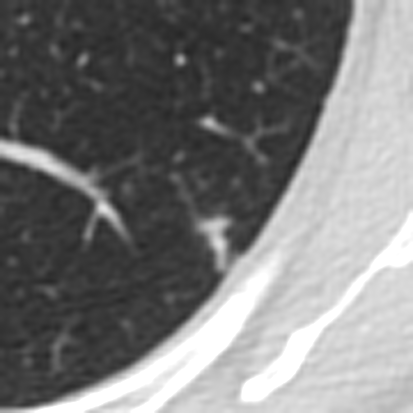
Chest CT, five magnified axial slices from top to bottom, lung window (level -450, width 1500 HU).
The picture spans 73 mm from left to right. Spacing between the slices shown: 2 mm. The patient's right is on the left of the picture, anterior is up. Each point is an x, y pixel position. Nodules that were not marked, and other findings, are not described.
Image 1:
This slice shows a solid nodule of about 0.8 x 0.6 cm in the lung. It is larger on the slices below. It lies at (214, 231).
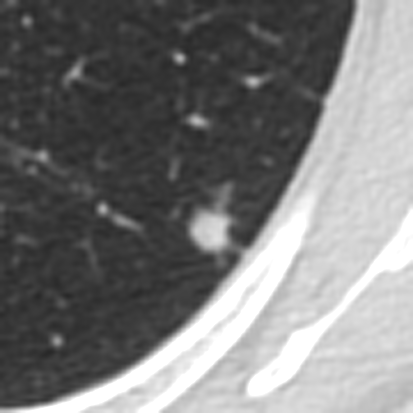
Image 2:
There is a solid nodule in the lung, measuring about 0.9 x 0.8 cm. Location on the image: (211, 228).
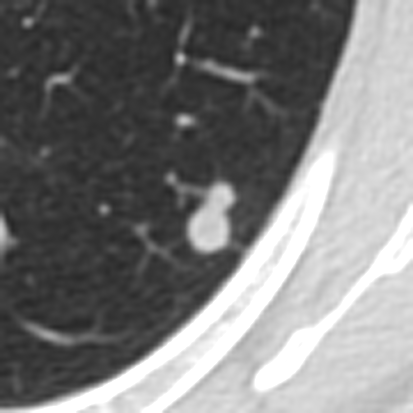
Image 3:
There is a solid nodule in the lung, close to the pleura, measuring about 1.3 x 0.7 cm.
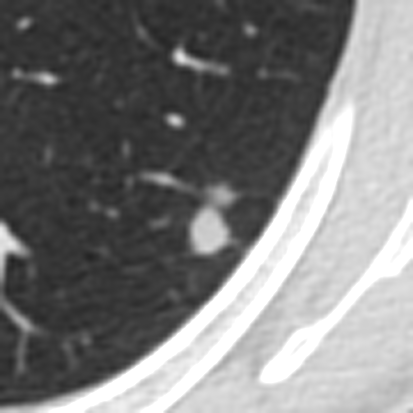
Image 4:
This slice shows a solid nodule of about 1.3 x 0.8 cm in the lung, peripheral.
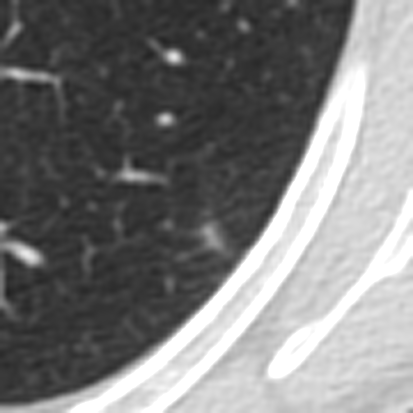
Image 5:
There is a solid nodule in the lung, measuring about 0.6 x 0.3 cm. This slice passes near its lower edge. It lies at (215, 235).
Impression: Solid nodule in the lung. It has a volume of about 470 mm³ and a craniocaudal extent of 11 mm.